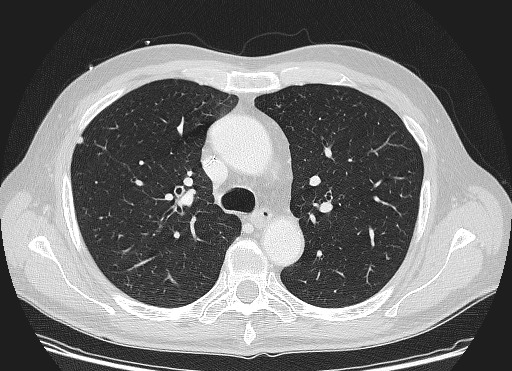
Thoracic CT, contrast-enhanced, series of five axial images, cranial to caudal, lung window.
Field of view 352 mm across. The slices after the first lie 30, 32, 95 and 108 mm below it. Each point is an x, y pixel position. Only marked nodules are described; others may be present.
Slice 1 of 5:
A nodule is seen in the upper zone of the right lung, anteriorly; it measures about 0.5 x 0.3 cm on this slice. It is larger on the slices below. It lies at (81, 140).
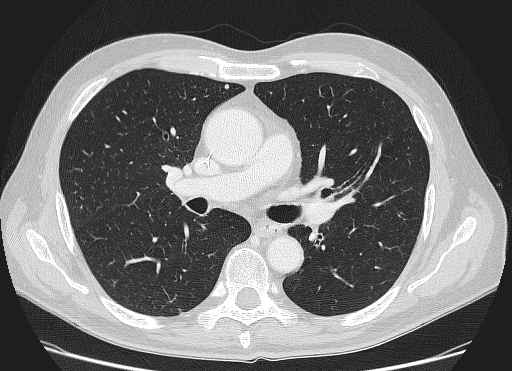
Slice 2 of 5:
There is a nodule in the mid zone of the right lung, anteriorly, against the mediastinum or hilum, measuring about 0.4 x 0.3 cm. It lies at (227, 86).
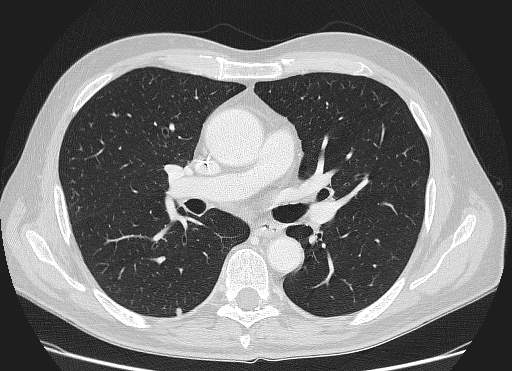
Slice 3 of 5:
There is a nodule in the right mid zone, posterior, abutting the pleura, measuring about 0.6 x 0.5 cm. It lies at (179, 312).
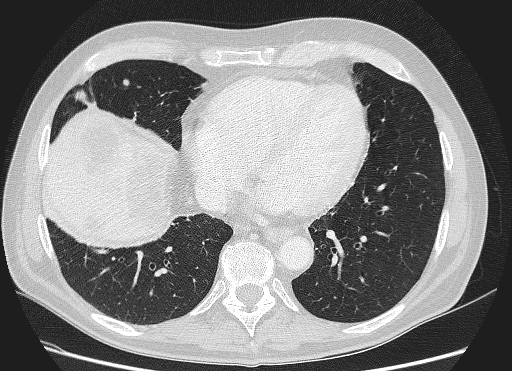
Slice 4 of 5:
This slice shows a solid nodule of about 0.5 x 0.5 cm in the right lower zone, anterior. This slice passes near its lower edge. Position: (126, 82).
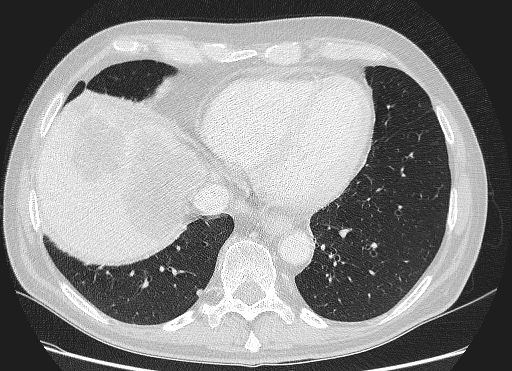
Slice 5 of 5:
This slice shows a solid nodule of about 0.6 x 0.4 cm in the right basal zone, posteriorly. It is dense throughout, with no ground-glass part. Location on the image: (199, 291).
IMPRESSION: Multiple pulmonary nodules in the right lung.